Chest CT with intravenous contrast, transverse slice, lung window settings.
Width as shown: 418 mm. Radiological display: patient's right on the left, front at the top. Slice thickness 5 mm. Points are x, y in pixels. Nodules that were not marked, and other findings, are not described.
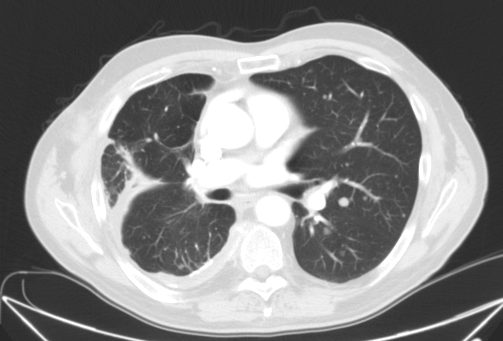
This slice shows ten pulmonary nodules. (1) 0.6 x 0.5 cm lung nodule in the right lung, posterior, subpleural, at (180, 266). (2) Lung nodule, 0.3 x 0.3 cm, in the mid zone of the left lung, anterior, subpleural, at (310, 71). (3) Lung nodule, 0.5 x 0.3 cm, in the mid zone of the left lung, anterior, surrounded by aerated lung, at (325, 96). (4) 0.7 x 0.5 cm lung nodule in the mid zone of the left lung, posteriorly, at (327, 232). (5) 0.5 x 0.4 cm lung nodule in the left mid lung, posterior, at (342, 254). (6) 1.0 x 0.9 cm lung nodule in the mid zone of the left lung, away from the chest wall, at (344, 202). (7) 0.5 x 0.4 cm lung nodule in the mid zone of the left lung, surrounded by aerated lung, at (347, 164). (8) 0.4 x 0.4 cm lung nodule in the mid zone of the left lung, away from the chest wall, at (364, 198). (9) 0.3 x 0.3 cm lung nodule in the mid zone of the left lung, surrounded by aerated lung, at (396, 176). (10) 0.3 x 0.3 cm lung nodule in the left mid lung, subpleural, at (403, 215).